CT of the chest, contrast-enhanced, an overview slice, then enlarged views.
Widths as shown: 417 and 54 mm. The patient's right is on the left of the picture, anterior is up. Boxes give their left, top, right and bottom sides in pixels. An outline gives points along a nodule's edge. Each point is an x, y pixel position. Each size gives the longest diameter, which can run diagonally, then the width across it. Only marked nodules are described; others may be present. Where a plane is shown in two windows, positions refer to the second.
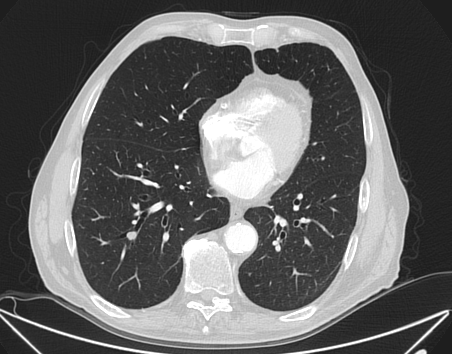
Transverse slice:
Two nodules are seen on this slice. (1) Solid nodule, 10 by 9 mm, in the lower zone of the right lung, posteriorly, away from the chest wall, within left=127, top=232, right=136, bottom=240. (2) 4 mm nodule in the lower zone of the left lung, posterior, surrounded by aerated lung, at (250, 274).
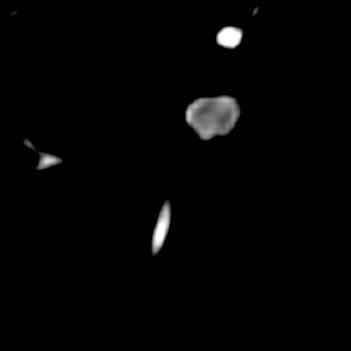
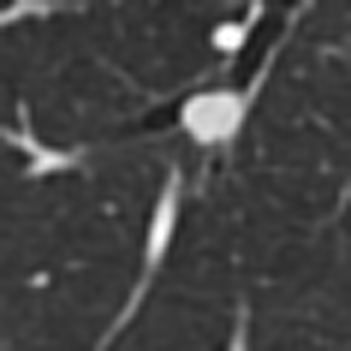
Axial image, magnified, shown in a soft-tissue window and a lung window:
A solid nodule is seen in the lung, surrounded by aerated lung; it measures about 10 by 9 mm on this slice. It is dense throughout, with no ground-glass part. Its outline runs through (186, 108) (185, 127) (205, 147) (223, 147) (242, 134) (238, 95) (201, 95).
Impression: These slices show multiple nodules in both lungs.